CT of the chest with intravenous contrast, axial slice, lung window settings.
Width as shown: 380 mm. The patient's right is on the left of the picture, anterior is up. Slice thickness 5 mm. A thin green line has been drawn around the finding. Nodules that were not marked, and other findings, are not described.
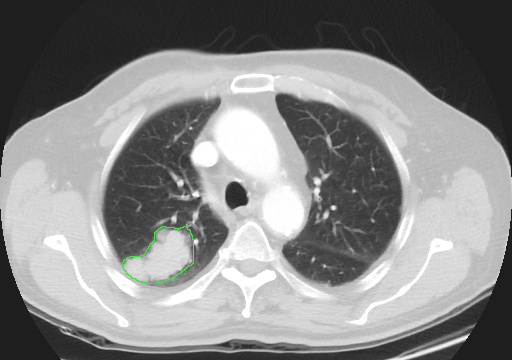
Description: This slice shows a solid lung mass of about 56 by 36 mm in the right upper lung, posterior, in contact with the chest wall pleura. It is dense throughout, with no ground-glass part.
Summary: Solid lung mass in the right upper lung, 56 mm.